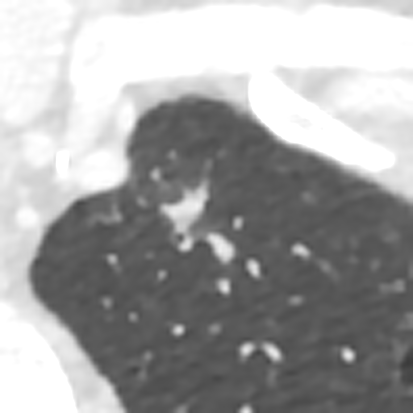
CT of the lungs, enlarged transverse slice, lung window.
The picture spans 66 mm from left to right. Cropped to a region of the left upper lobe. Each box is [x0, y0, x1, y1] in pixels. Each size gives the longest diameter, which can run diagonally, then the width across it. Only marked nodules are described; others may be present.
Findings: There is a solid pulmonary nodule in the left upper lobe, measuring about 0.7 x 0.5 cm. It is larger on the slices above. It lies within [168, 188, 199, 232].